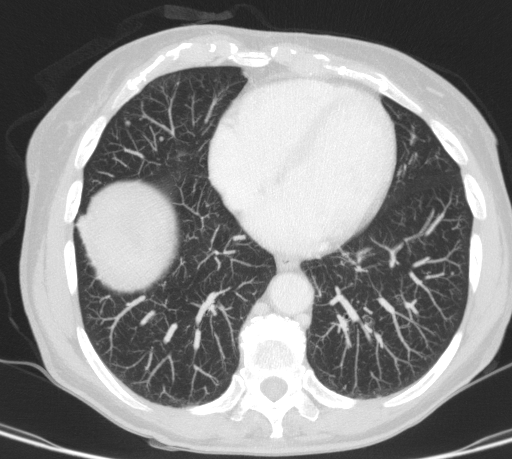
CT of the chest, contrast-enhanced, 9 mm axial MIP, lung window (level -450, width 1500 HU).
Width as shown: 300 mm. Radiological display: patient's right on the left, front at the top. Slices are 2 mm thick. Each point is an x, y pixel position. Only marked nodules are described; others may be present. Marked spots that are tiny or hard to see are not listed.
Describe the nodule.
Lung nodule in the right basal zone, anteriorly, about 0.4 x 0.2 cm.
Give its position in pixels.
Location on the image: (161, 138).